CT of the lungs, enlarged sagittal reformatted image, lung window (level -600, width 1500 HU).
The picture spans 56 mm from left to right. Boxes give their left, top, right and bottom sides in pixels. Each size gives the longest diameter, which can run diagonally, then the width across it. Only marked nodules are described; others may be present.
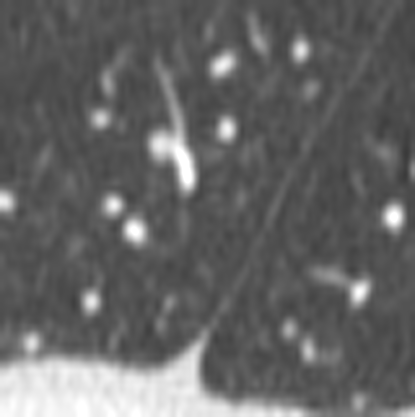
Findings: Nodule in the lung, about 5 x 3 mm. Location on the image: left=153, top=127, right=175, bottom=163.
Summary: 5 mm nodule in the lung.